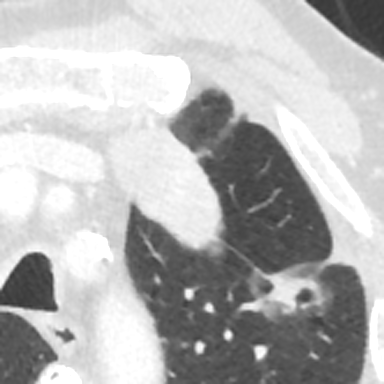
Thoracic CT, four magnified axial slices from top to bottom, lung window.
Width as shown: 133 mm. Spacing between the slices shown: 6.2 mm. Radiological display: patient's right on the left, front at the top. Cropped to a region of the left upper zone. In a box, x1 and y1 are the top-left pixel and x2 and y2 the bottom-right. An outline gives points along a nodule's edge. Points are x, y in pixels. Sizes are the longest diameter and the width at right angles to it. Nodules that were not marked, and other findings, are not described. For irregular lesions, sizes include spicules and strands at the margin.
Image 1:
This slice shows two pulmonary lesions. (1) 4.8 x 2.7 cm solid lung mass in the upper zone of the left lung, outline 117,141 111,149 111,174 118,190 162,230 193,249 209,244 219,222 219,205 207,176 182,145 162,127 133,132. (2) 1.6 x 1.4 cm solid nodule in the left lung, within x1=268 y1=275 x2=310 y2=309.
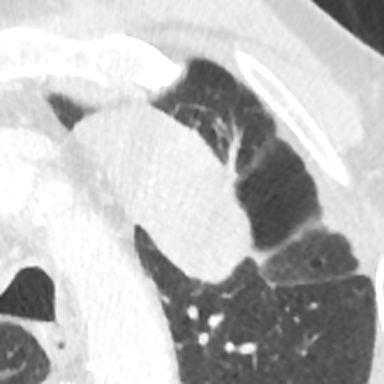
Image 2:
Solid lung mass in the upper zone of the left lung, about 7.5 x 4.2 cm. Its outline runs through 76,126 74,135 79,144 104,167 130,221 183,274 195,281 214,284 249,257 251,232 237,201 235,177 189,128 152,106 122,106 91,116.
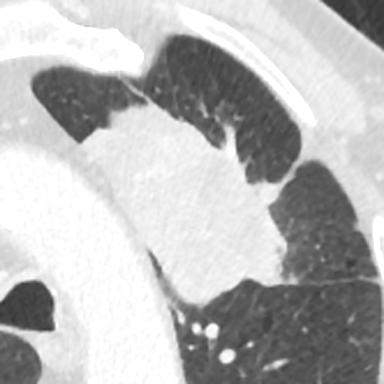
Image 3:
There is a solid lung mass in the left upper lung, against the mediastinum or hilum, measuring about 8.4 x 5.3 cm. It is dense throughout, with no ground-glass part. Its edge follows 93,134 86,151 104,170 128,226 181,297 211,304 246,279 283,283 277,248 284,236 249,188 232,144 224,153 147,109 115,113 110,129.
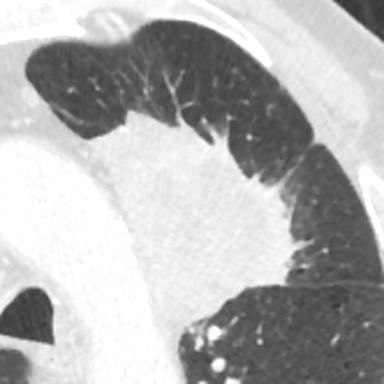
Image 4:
Solid lung mass in the upper zone of the left lung, abutting the mediastinal or hilar structures, about 8.4 x 6.7 cm. Its outline runs through 129,113 90,141 176,346 186,325 244,288 282,286 293,240 278,185 244,178 216,138 182,121.
Summary: Two lesions are seen on these slices in the left lung.